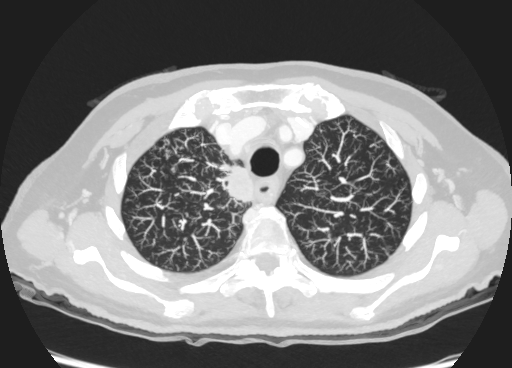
CT of the lungs, contrast-enhanced, 9 mm axial MIP, lung window (level -450, width 1500 HU).
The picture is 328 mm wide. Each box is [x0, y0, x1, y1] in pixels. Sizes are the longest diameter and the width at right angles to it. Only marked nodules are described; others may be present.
There are two pulmonary nodules on this projection. (1) 0.5 x 0.4 cm pulmonary nodule in the right upper lung, within [222, 166, 229, 170]. (2) 2.6 x 1.9 cm solid pulmonary nodule in the upper zone of the right lung, within [226, 166, 254, 202].